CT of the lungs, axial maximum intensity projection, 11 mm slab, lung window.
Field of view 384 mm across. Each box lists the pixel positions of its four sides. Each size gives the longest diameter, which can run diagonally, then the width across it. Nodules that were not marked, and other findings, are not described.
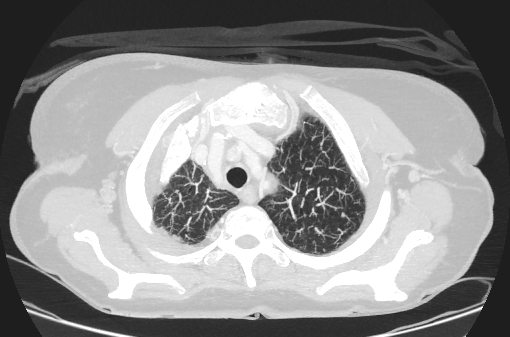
On this image: There is a lesion in the right upper lobe, anterior, measuring about 25 by 16 mm. Its bounding box is left=162, top=129, right=188, bottom=157.
IMPRESSION: 25 mm lesion in the right upper lobe.